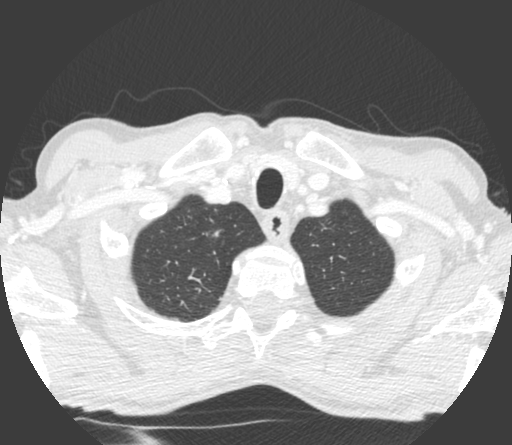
CT of the chest with intravenous contrast, four axial slices from top to bottom, lung window.
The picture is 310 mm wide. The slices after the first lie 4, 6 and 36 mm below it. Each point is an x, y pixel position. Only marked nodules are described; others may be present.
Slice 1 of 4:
A solid lung nodule is seen in the right upper lobe; it measures about 0.3 x 0.2 cm on this slice. Location on the image: (217, 233).
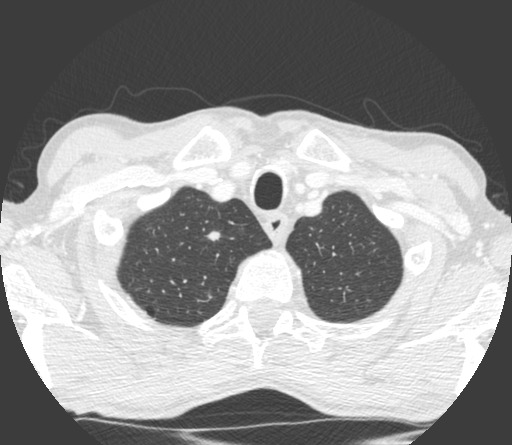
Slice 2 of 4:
About 0.8 x 0.5 cm here. This is its widest level. It is dense throughout, with no ground-glass part. Location on the image: (214, 236).
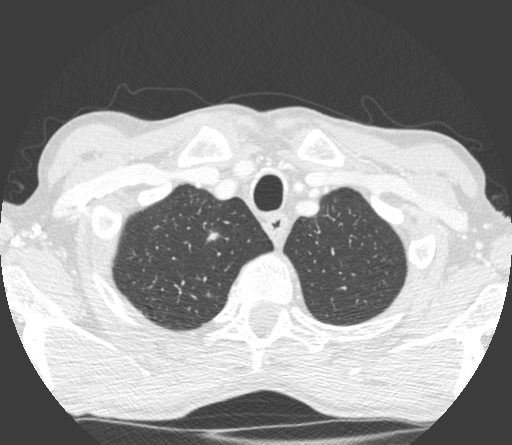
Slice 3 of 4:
About 0.5 x 0.3 cm here. Location on the image: (213, 236).
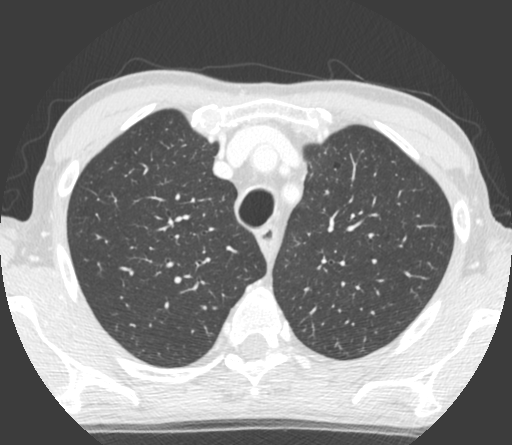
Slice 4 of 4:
No marked nodule on this slice.
Conclusion: Solid lung nodule in the right upper lobe, up to 0.8 cm on these images.